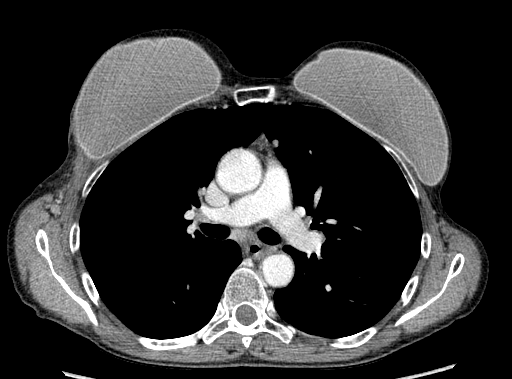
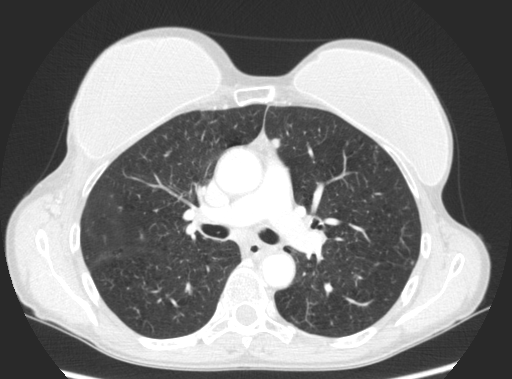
CT of the chest, axial image, shown in a soft-tissue window and a lung window.
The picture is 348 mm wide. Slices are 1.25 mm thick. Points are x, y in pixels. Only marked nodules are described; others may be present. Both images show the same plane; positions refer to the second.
On this image: There is a solid nodule in the left lung, anterior, abutting the mediastinal or hilar structures, measuring about 7 mm. It is dense throughout, with no ground-glass part. Location on the image: (276, 143).
Summary: Left lung: solid nodule, 7 mm in average diameter.